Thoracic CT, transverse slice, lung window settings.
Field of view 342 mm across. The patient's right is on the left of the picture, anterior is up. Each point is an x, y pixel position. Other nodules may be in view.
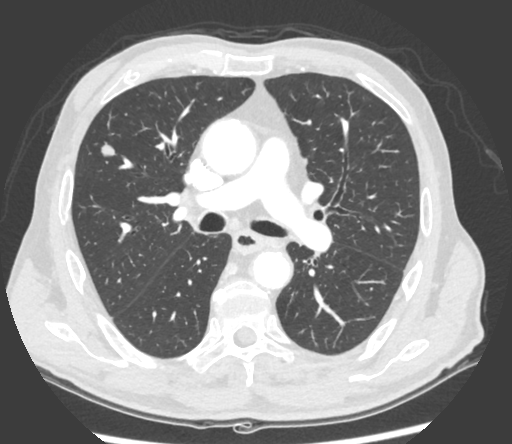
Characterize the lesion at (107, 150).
Solid lung nodule in the right mid lung, anteriorly, about 1.1 x 0.8 cm. It is of uniform soft-tissue density and hides the vessels within it.